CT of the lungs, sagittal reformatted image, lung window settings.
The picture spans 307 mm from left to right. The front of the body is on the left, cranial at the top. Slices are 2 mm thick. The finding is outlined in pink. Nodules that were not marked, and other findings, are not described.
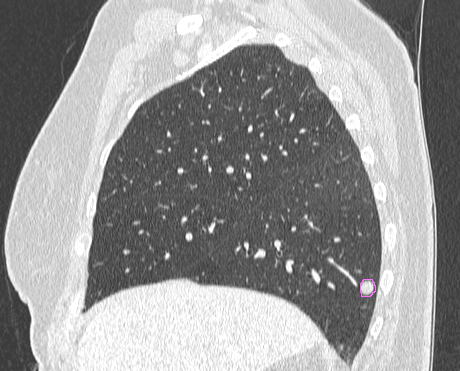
This plane shows a solid nodule of about 12 by 10 mm in the basal lung, posterior.